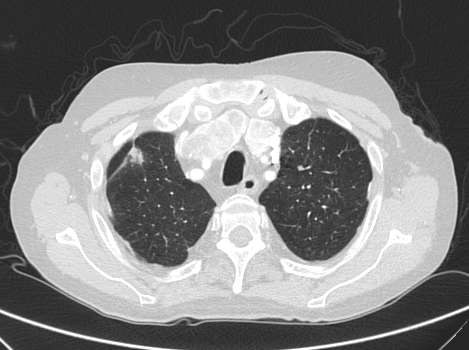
CT of the chest, axial image at the level of the upper lung zones, lung window settings.
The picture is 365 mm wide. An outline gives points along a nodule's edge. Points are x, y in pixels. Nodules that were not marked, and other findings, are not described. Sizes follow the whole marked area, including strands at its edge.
- Findings: Solid nodule in the right upper lobe, anterior, about 1.6 x 1.2 cm. It is larger on the slices below.
- Position: (132, 147) (131, 150) (127, 154) (128, 155) (131, 154) (134, 158) (130, 159) (131, 162) (135, 161) (142, 165) (144, 160) (142, 158) (141, 150) (135, 149).